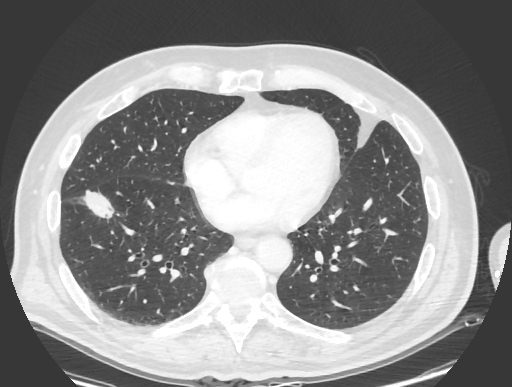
CT of the chest, contrast-enhanced, axial slice, lung window settings.
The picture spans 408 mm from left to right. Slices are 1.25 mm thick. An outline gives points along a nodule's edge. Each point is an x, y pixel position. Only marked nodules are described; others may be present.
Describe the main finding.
There is a lung mass in the right lung, close to the pleura, measuring about 31 x 17 mm.
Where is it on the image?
Its outline runs through 86,189 85,196 83,198 86,206 100,217 106,219 109,219 112,217 114,208 109,200 103,194 99,192 93,192 89,189.